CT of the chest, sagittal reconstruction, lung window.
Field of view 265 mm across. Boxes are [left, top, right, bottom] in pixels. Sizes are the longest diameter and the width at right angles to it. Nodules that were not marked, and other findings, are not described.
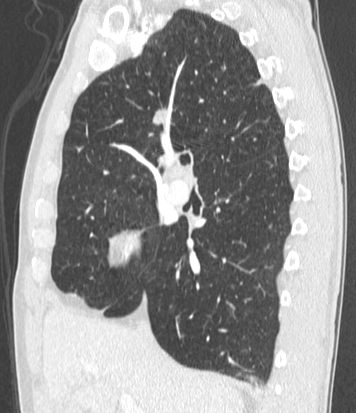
FINDINGS: This plane shows a solid nodule of about 15 by 10 mm in the upper lobe. Its bounding box is [153, 108, 167, 124].
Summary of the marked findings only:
Upper lobe: solid nodule, 15 mm.